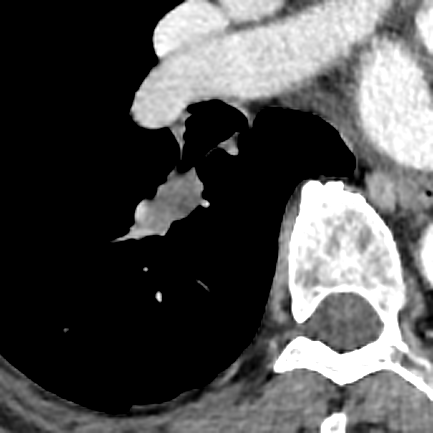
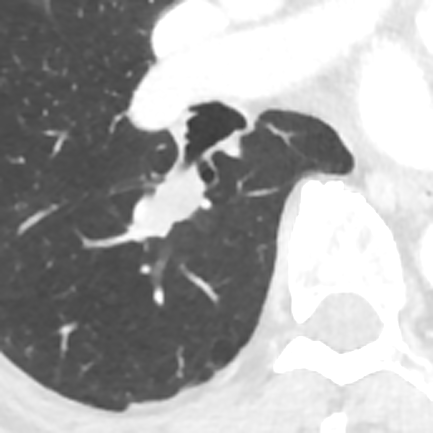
Chest CT, targeted axial slice, shown in a soft-tissue window and a lung window.
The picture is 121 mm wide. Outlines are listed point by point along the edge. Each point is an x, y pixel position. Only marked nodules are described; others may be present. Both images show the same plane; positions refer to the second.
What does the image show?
Solid nodule in the lung, surrounded by aerated lung, about 27 by 15 mm.
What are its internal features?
It is of uniform soft-tissue density and hides the vessels within it. It is of soft-tissue attenuation, about 40 HU.
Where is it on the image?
Outline: (198, 167) (185, 173) (174, 169) (152, 196) (145, 196) (139, 202) (129, 232) (134, 241) (163, 241) (180, 223) (190, 220) (198, 212) (205, 195) (205, 184).